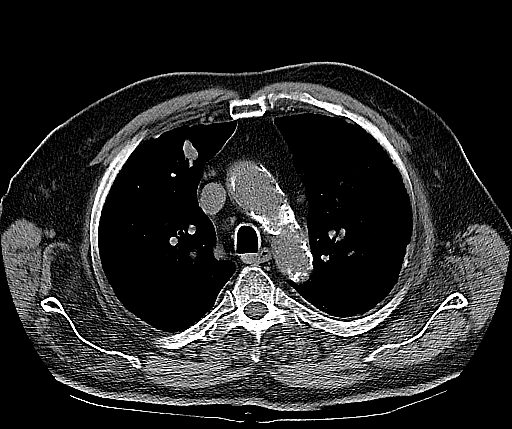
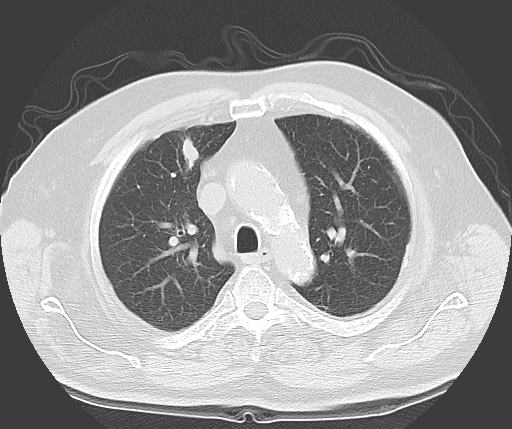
Thoracic CT, transverse slice at the level of the upper lung zones, mediastinal window, then lung window.
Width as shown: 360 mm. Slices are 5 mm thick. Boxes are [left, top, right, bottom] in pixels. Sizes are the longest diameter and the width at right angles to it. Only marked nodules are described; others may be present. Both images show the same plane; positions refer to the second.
On this image: Solid pulmonary nodule in the right upper lobe, anterior, about 24 x 10 mm. It is of soft-tissue attenuation, about 20 HU. Position: [183, 133, 197, 166].
Impression: 24 mm solid pulmonary nodule in the right upper lobe.